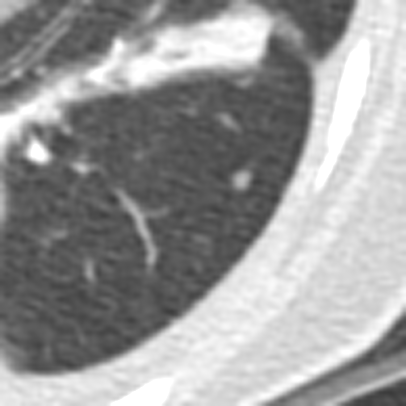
Chest CT, targeted axial image, lung window.
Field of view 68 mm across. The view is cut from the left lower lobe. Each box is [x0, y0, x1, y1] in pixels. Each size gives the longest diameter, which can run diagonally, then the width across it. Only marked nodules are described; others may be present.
FINDINGS: Lung nodule in the left lower lobe, about 0.4 x 0.3 cm. It lies within [235, 172, 250, 191].